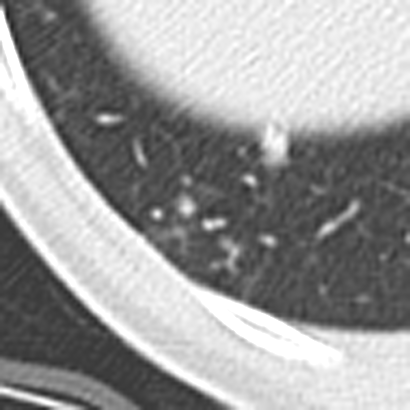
Thoracic CT, magnified axial slice, lung window (level -600, width 1600 HU).
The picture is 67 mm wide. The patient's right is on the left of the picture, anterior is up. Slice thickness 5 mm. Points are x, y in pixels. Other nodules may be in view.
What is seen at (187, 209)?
Nodule, about 6 x 4 mm.
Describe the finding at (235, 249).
Nodule, about 6 mm.
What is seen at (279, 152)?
Nodule, about 6 mm.